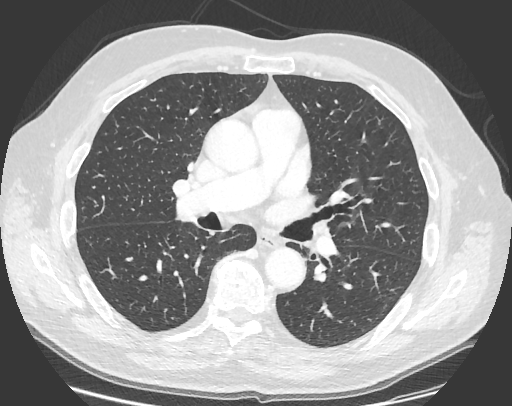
Chest CT, series of five axial images, cranial to caudal, lung window.
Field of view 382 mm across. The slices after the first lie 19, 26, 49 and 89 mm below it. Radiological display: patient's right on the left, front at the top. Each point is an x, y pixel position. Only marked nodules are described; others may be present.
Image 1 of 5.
No nodule is marked on this slice.
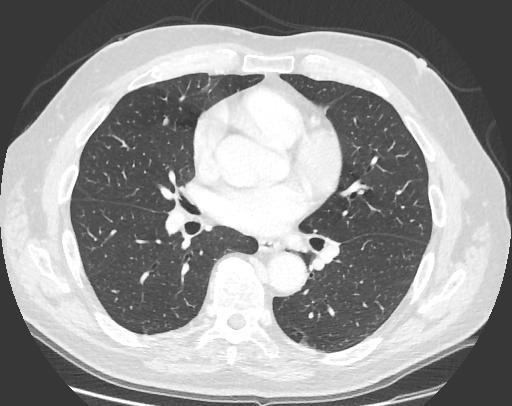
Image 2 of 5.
This slice shows a solid nodule of about 7 by 4 mm in the right mid zone, anteriorly. This slice passes near its upper edge. Position: (167, 120).
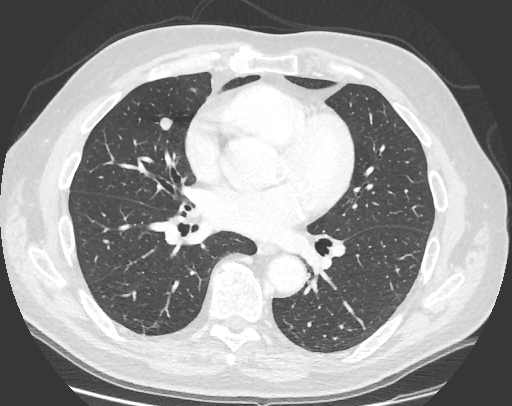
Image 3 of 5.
Solid nodule in the right mid zone, anterior, surrounded by aerated lung, about 10 by 9 mm. It is dense throughout, with no ground-glass part. It lies at (165, 124).
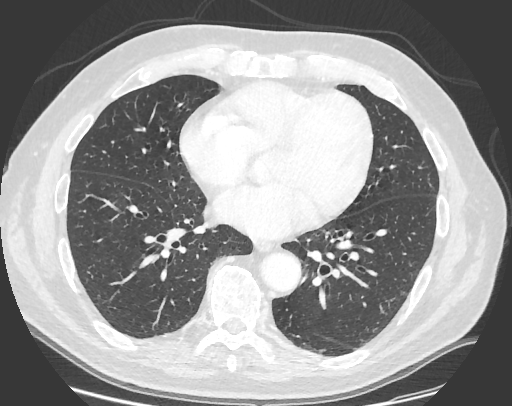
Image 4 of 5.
No nodule is recorded at this level.
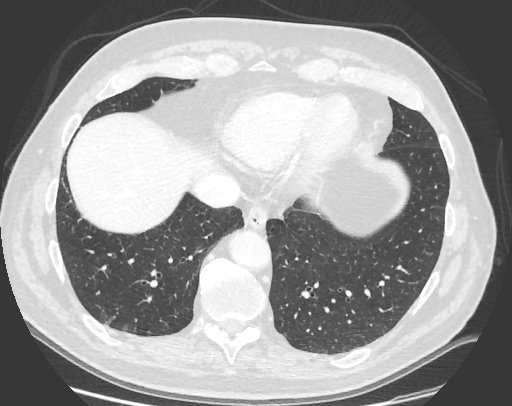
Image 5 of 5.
No nodule is recorded at this level.
Summary: Solid nodule in the mid zone of the right lung, up to 10 mm on these images.